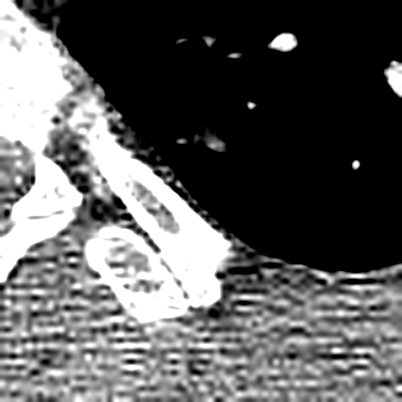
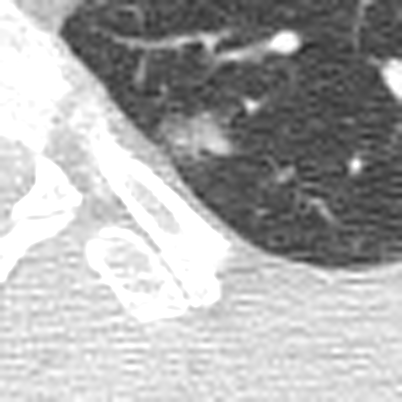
CT of the chest, several views of one nodule.
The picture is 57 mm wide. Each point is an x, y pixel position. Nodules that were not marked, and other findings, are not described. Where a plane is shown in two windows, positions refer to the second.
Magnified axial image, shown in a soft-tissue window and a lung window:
There is an ovoid subsolid nodule in the lung, measuring about 11 by 8 mm.
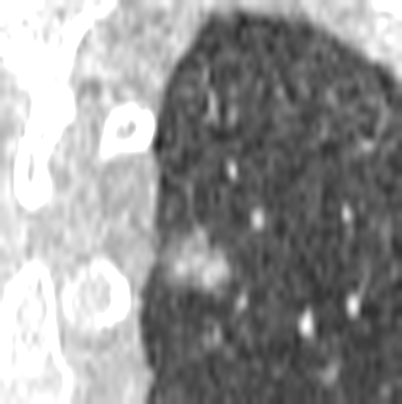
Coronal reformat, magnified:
An oval subsolid nodule is seen in the lung; it measures about 11 by 7 mm on this plane.
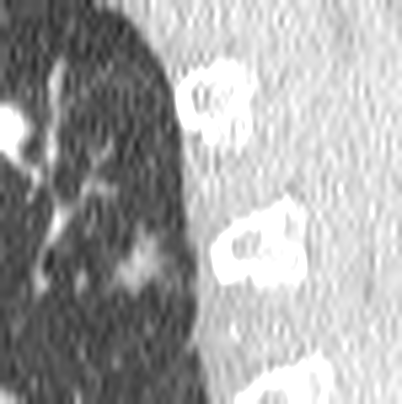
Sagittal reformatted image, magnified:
Subsolid nodule in the lung, about 8 by 6 mm. Location on the image: (143, 263).
Conclusion: Subsolid nodule in the lung. It measures 11 by 8 mm on its widest slice and 6 mm from top to bottom, volume about 290 mm³.